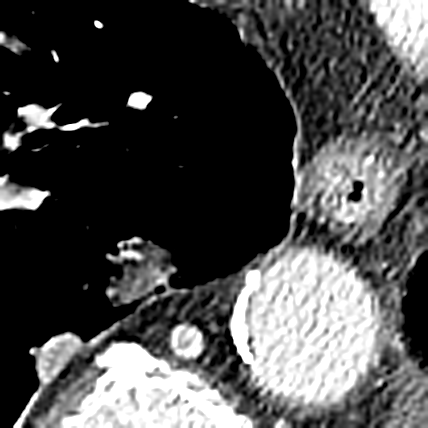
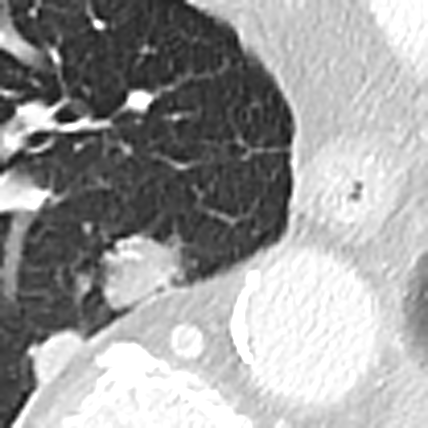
Thoracic CT, transverse slice, magnified, mediastinal window, then lung window.
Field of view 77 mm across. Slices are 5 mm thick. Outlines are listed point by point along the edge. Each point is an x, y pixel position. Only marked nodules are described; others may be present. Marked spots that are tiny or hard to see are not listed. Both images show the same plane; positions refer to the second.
FINDINGS: At least two nodules are seen on this slice. (1) 1.1 x 0.7 cm nodule, outline (72, 334) (41, 348) (33, 375) (42, 385) (49, 384) (76, 353) (85, 351). (2) 1.8 x 1.4 cm solid nodule, outline (184, 248) (154, 239) (117, 243) (99, 265) (104, 303) (114, 312) (140, 316) (160, 297) (176, 298) (188, 277).
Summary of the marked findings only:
Multiple pulmonary nodules, up to 1.8 cm here.